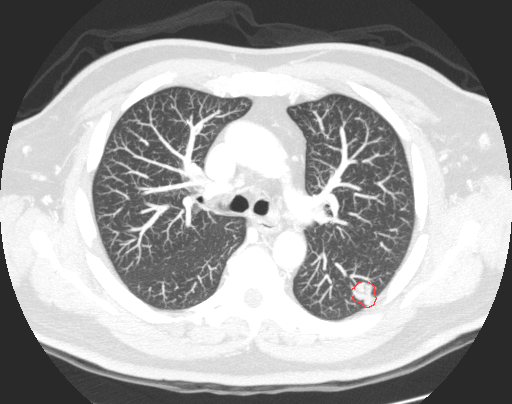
Chest CT, contrast-enhanced, axial maximum intensity projection, 9 mm slab, lung window settings.
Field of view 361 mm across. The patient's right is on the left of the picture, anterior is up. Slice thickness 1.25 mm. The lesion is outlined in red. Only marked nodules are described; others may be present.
A solid pulmonary nodule is seen in the left lung, posteriorly; it measures about 1.8 x 1.6 cm on this projection.